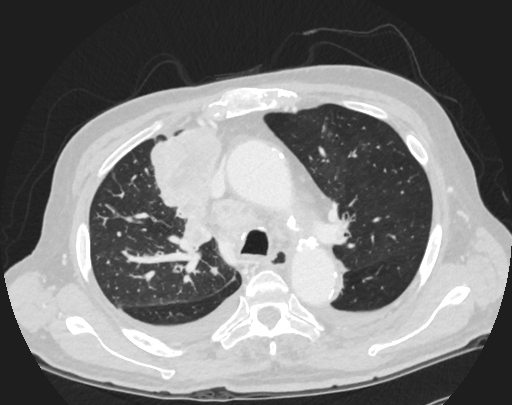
CT of the chest, whole-chest slice followed by magnified views.
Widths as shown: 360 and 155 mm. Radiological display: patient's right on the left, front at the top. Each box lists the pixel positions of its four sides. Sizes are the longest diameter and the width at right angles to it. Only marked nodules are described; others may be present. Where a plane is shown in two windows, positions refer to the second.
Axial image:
There is a lobulated or irregular solid mass in the right upper zone, anteriorly, measuring about 86 by 48 mm. Its bounding box is left=152, top=127, right=221, bottom=248.
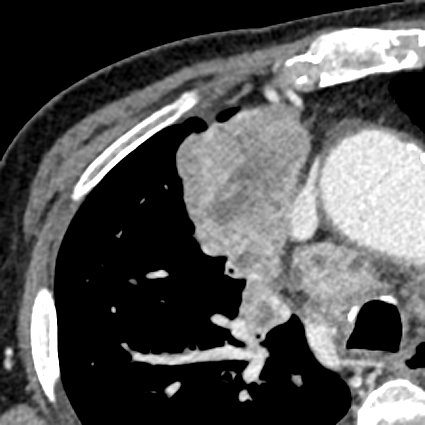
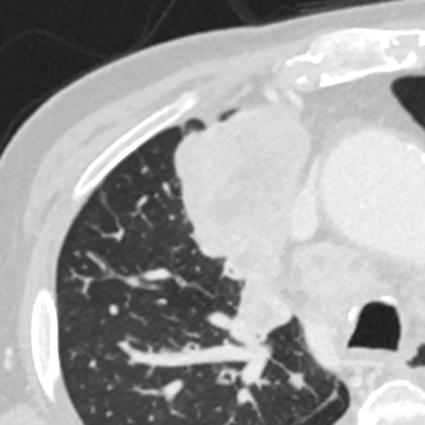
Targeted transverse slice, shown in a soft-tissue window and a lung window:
A lobulated or irregular solid mass is seen in the lung; it measures about 86 by 48 mm on this slice. On the soft-tissue window it remains visible, about 90 HU. It lies within left=177, top=104, right=311, bottom=337.
Conclusion: Solid mass in the upper zone of the right lung, up to 86 mm on these images.